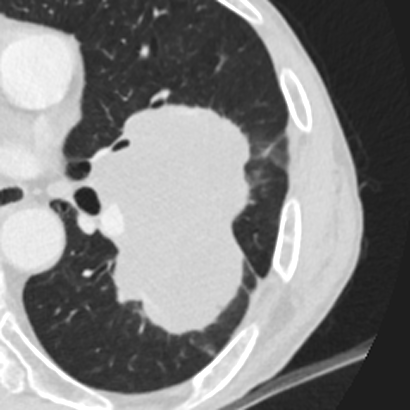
CT of the chest, transverse slice, magnified, lung window settings.
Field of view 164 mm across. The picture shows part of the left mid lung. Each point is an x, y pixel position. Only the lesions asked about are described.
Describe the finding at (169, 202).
Solid mass in the left mid zone, about 93 x 67 mm.